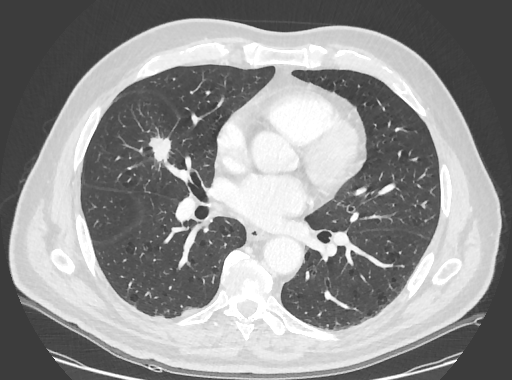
CT of the lungs with intravenous contrast, axial slice, lung window.
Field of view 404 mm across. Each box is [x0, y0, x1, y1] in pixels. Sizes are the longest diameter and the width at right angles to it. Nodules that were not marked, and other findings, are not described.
Description: Solid lung mass in the right lung, about 22 x 17 mm. It is larger on the slices below. Its bounding box is [149, 136, 170, 162].